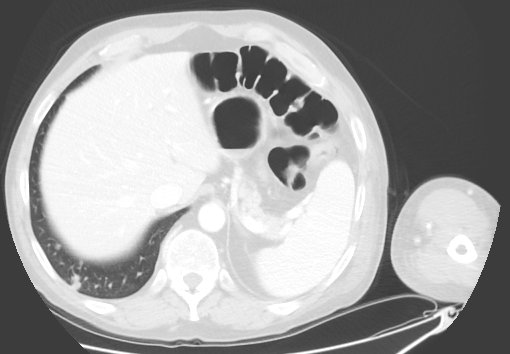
Thoracic CT, contrast-enhanced, axial image, lung window (level -600, width 1600 HU).
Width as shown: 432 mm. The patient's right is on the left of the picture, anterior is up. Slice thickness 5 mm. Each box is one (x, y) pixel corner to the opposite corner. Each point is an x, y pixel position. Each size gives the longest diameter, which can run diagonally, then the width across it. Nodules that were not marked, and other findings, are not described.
FINDINGS: Two nodules are seen on this slice. (1) 6 mm nodule in the right lung, posterior, at (57, 247). (2) Solid nodule, 14 by 8 mm, in the right lung, posteriorly, in contact with the chest wall pleura, within (72, 274) to (81, 290).
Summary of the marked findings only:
Multiple pulmonary nodules in the right lung, up to 14 mm here.